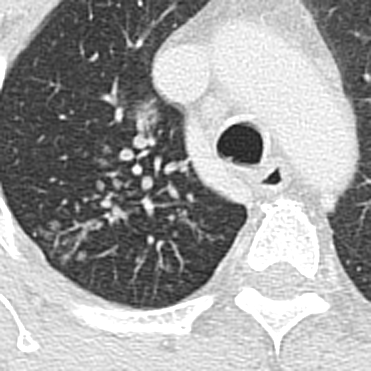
Chest CT, series of six enlarged axial images, cranial to caudal, lung window (level -500, width 1500 HU).
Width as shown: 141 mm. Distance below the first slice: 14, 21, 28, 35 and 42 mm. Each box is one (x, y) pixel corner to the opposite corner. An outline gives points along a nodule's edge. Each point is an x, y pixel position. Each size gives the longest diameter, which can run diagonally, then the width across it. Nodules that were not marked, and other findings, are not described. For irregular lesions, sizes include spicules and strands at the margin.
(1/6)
At least five lesions are seen on this slice. (1) Nodule, 6 x 4 mm, subpleural, within (40, 230) to (53, 241). (2) 5 mm nodule, subpleural, within (50, 221) to (61, 231). (3) Nodule, 4 mm, within (78, 253) to (87, 260). (4) 9 x 6 mm nodule, within (79, 215) to (101, 229). (5) Group of merging nodules or irregular mass, 31 x 10 mm, outline 154,96 138,108 136,128 144,133 112,161 112,165 117,165 137,153 145,143 146,131 159,125 161,118.
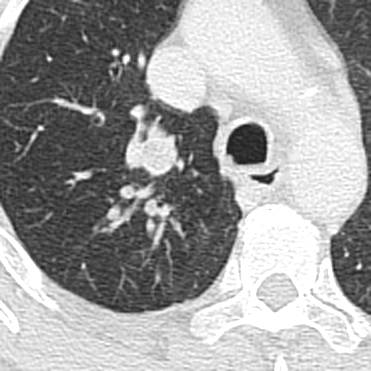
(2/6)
There is a solid nodule in the lung, measuring about 18 x 14 mm. Outline: 133,150 130,156 133,166 143,167 150,173 165,175 175,163 175,152 160,140 148,142.
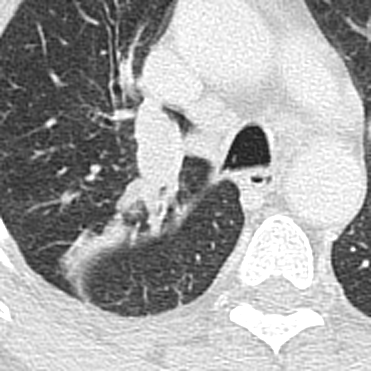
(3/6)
There is a solid mass in the lung, against the mediastinum or hilum, measuring about 50 x 26 mm. Its edge follows 148,102 141,106 134,128 138,173 120,200 120,210 143,210 147,224 157,233 177,194 177,175 185,150 169,120 154,103.
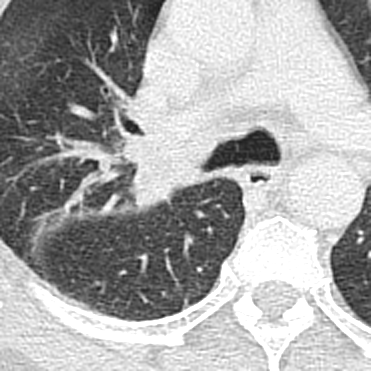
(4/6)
A solid mass is seen in the lung, against the mediastinum or hilum; it measures about 37 x 29 mm on this slice. It is dense throughout, with no ground-glass part. Its outline runs through 131,117 142,129 142,133 127,138 124,144 124,156 134,167 136,198 140,208 151,206 172,192 206,178 189,152 172,135 138,116.
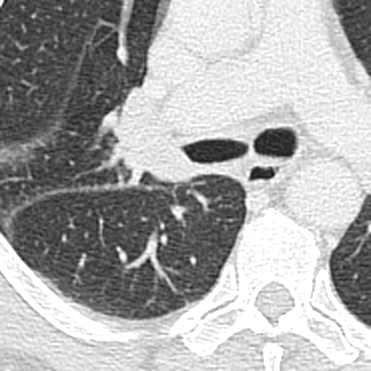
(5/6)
A solid mass is seen in the lung, abutting the mediastinal or hilar structures; it measures about 41 x 27 mm on this slice. Its outline runs through 135,86 128,98 116,132 118,149 112,166 123,164 132,173 130,182 137,185 145,175 166,183 187,181 192,174 193,166 167,132 143,92.
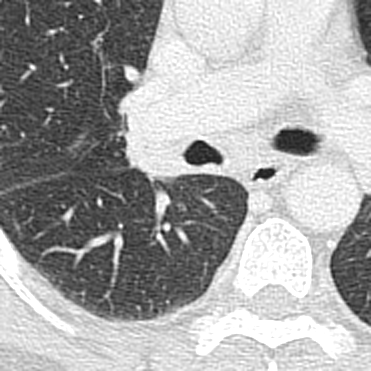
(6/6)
A group of merging nodules or irregular mass is seen in the lung; it measures about 35 x 14 mm on this slice. Its outline runs through 122,101 118,108 126,119 124,152 131,168 148,179 163,179 175,175 175,169 172,166 151,157 143,150 137,136 137,128 128,115 129,102.
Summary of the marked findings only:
These slices show multiple lesions.